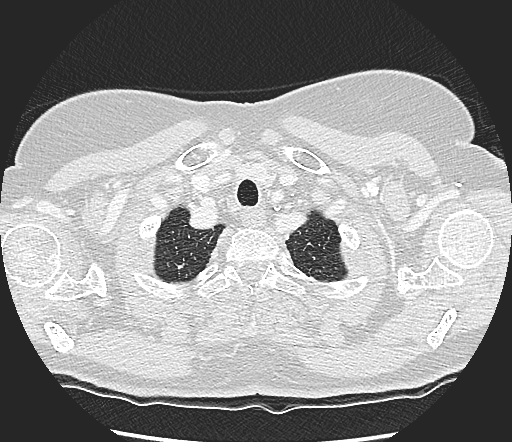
Chest CT with intravenous contrast, axial image, lung window settings.
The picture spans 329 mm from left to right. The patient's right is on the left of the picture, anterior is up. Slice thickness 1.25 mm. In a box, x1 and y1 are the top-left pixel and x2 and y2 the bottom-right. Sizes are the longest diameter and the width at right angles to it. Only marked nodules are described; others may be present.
Nodule in the right upper lobe, posterior, close to the pleura, about 5 x 3 mm. Its bounding box is x1=178 y1=263 x2=184 y2=269.